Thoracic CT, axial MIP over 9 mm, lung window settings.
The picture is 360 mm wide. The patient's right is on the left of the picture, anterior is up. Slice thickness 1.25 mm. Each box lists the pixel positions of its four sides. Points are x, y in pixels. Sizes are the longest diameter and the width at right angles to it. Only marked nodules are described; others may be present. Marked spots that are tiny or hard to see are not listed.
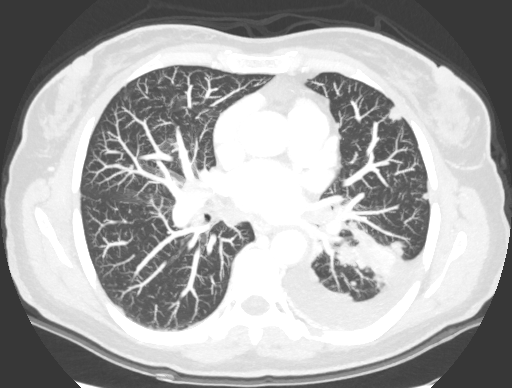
FINDINGS: At least four nodules are seen on this projection. (1) Nodule, 5 mm, in the left lung, posteriorly, within left=350, top=281, right=356, bottom=286. (2) 12 by 11 mm solid nodule in the left lung, anterior, within left=386, top=107, right=402, bottom=121. (3) 12 by 10 mm nodule in the left lung, posteriorly, within left=390, top=242, right=404, bottom=256. (4) 5 mm solid nodule in the left lung, at (426, 196).
Impression: Multiple pulmonary nodules in the left lung, up to 12 mm here.